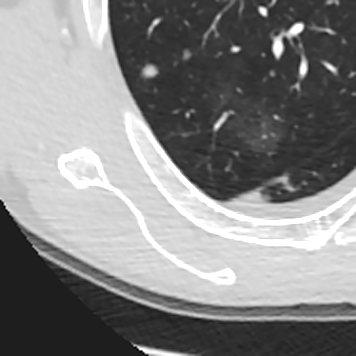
Thoracic CT, series of seven magnified axial images, cranial to caudal, lung window.
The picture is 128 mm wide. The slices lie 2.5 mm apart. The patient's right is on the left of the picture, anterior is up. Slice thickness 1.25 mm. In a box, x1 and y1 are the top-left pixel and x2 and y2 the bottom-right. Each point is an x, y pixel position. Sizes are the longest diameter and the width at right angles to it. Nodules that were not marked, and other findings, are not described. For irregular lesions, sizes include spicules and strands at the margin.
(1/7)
Three nodules are seen on this slice. (1) Nodule, 6 mm, peripheral, within x1=143 y1=63 x2=159 y2=77. (2) 4 mm nodule, surrounded by aerated lung, within x1=183 y1=50 x2=191 y2=60. (3) Solid nodule, 15 x 6 mm, within x1=228 y1=187 x2=269 y2=203.
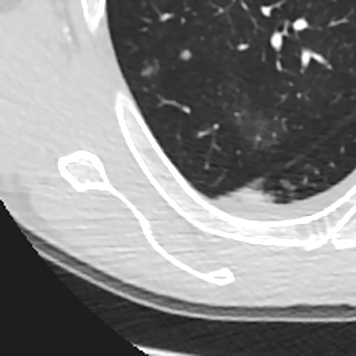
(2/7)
Three nodules are seen on this slice. (1) Nodule, 5 x 3 mm, within x1=141 y1=67 x2=151 y2=77. (2) 4 mm nodule, away from the chest wall, within x1=180 y1=51 x2=191 y2=62. (3) 21 x 10 mm solid nodule, within x1=216 y1=180 x2=275 y2=205.
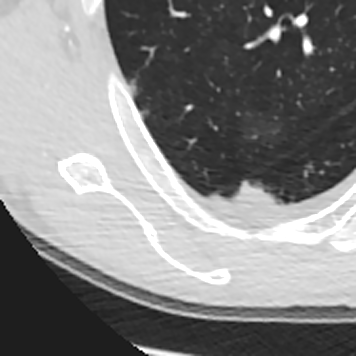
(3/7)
This slice shows at least three nodules. (1) 7 x 4 mm nodule, within x1=128 y1=79 x2=138 y2=97. (2) 4 mm nodule, within x1=139 y1=109 x2=149 y2=118. (3) Irregular nodule or cluster of touching nodules, 28 x 10 mm, abutting the pleura, within x1=208 y1=181 x2=284 y2=208.
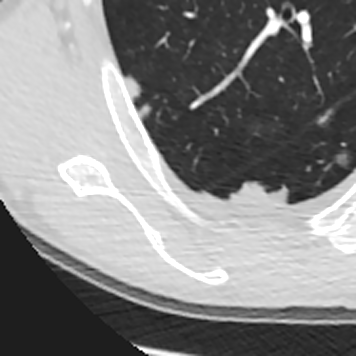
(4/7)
At least three nodules are seen on this slice. (1) Cluster of touching nodules or irregular nodule, 18 x 7 mm, abutting the pleura, within x1=123 y1=74 x2=149 y2=121. (2) Solid nodule, 22 x 11 mm, against the costal pleura, within x1=229 y1=179 x2=290 y2=208. (3) 6 mm nodule, within x1=337 y1=154 x2=349 y2=168.
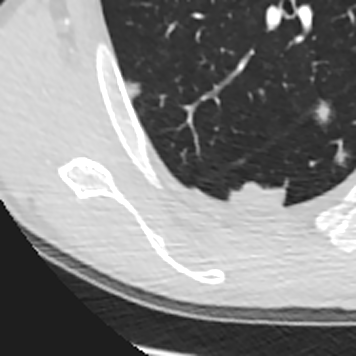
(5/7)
Four nodules are seen on this slice. (1) Nodule, 7 x 5 mm, within x1=126 y1=82 x2=140 y2=101. (2) Solid nodule, 21 x 12 mm, abutting the pleura, within x1=227 y1=181 x2=285 y2=208. (3) Nodule, 9 x 6 mm, away from the chest wall, within x1=314 y1=100 x2=329 y2=125. (4) Nodule, 7 mm, within x1=335 y1=147 x2=351 y2=167.
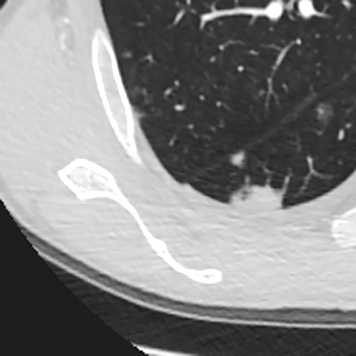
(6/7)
This slice shows three pulmonary nodules. (1) Nodule, 6 mm, within x1=231 y1=152 x2=245 y2=167. (2) Solid nodule, 21 x 12 mm, against the costal pleura, within x1=229 y1=185 x2=285 y2=214. (3) 5 mm nodule, within x1=318 y1=103 x2=328 y2=117.
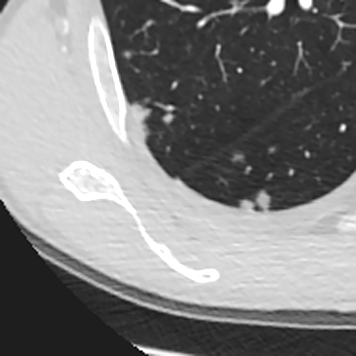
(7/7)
At least seven nodules are seen on this slice. (1) Nodule, 3 mm, within x1=126 y1=51 x2=132 y2=58. (2) 14 x 8 mm nodule, within x1=131 y1=105 x2=151 y2=142. (3) Nodule, 4 mm, close to the pleura, within x1=163 y1=114 x2=172 y2=125. (4) Nodule, 5 mm, within x1=232 y1=154 x2=245 y2=163. (5) 13 x 8 mm irregular nodule or cluster of touching nodules, within x1=240 y1=189 x2=273 y2=210. (6) 3 mm nodule, surrounded by aerated lung, within x1=269 y1=147 x2=275 y2=154. (7) 3 mm nodule, surrounded by aerated lung, at (343, 130).
Conclusion: Multiple pulmonary nodules.